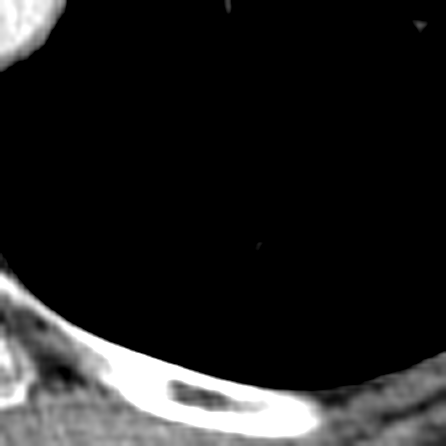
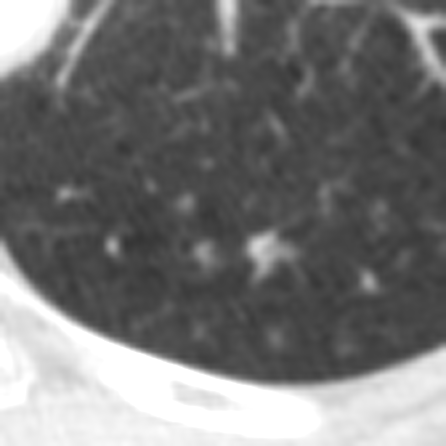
CT of the chest, axial slice, magnified, shown in a soft-tissue window and a lung window.
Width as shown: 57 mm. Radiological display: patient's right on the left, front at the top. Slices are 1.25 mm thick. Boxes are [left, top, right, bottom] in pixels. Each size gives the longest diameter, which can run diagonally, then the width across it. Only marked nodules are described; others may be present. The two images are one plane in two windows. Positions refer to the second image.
FINDINGS: There are two pulmonary nodules on this slice. (1) Nodule, 0.4 x 0.4 cm, within [196, 239, 224, 269]. (2) Nodule, 0.7 x 0.6 cm, within [246, 234, 301, 280].
Impression: Multiple pulmonary nodules, up to 0.7 cm here.